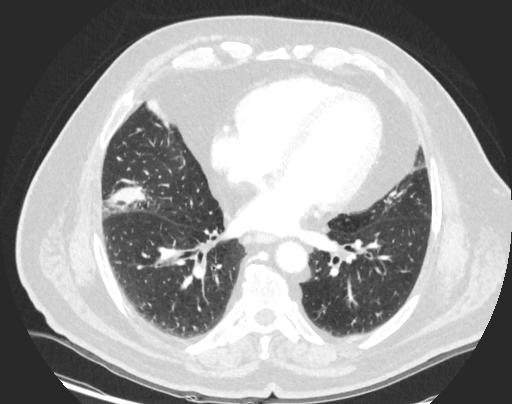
Chest CT, contrast-enhanced, four axial slices from top to bottom, lung window settings.
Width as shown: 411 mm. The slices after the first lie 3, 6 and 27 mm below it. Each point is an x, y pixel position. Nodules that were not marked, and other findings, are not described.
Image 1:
A solid mass is seen in the right lung; it measures about 30 x 12 mm on this slice. Location on the image: (128, 196).
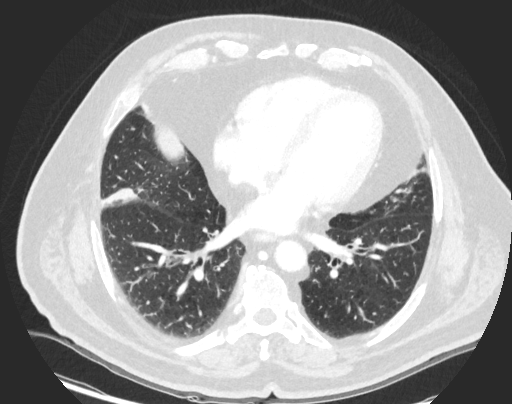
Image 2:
The mass measures about 26 x 10 mm here. It lies at (122, 194).
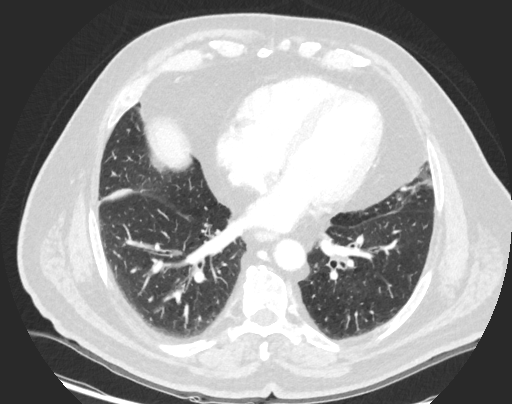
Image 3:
About 21 x 5 mm here. Position: (122, 193).
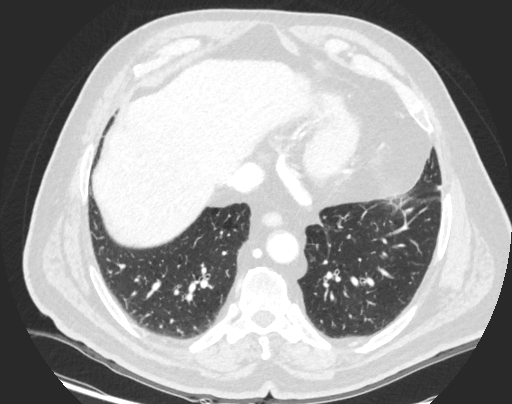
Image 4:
No marked nodule on this slice.
IMPRESSION: Solid mass in the right lung, up to 30 mm on these images.